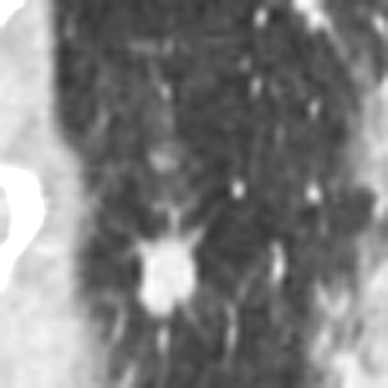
Chest CT, targeted coronal reformat, lung window (level -550, width 1400 HU).
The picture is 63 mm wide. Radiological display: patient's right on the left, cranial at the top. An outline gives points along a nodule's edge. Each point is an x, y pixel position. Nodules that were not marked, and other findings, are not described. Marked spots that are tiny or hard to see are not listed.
This plane shows a solid nodule of about 1.4 x 1.1 cm in the lung. It is of uniform soft-tissue density and hides the vessels within it. Its outline runs through 190,234 167,234 142,250 144,297 152,313 171,312 197,286.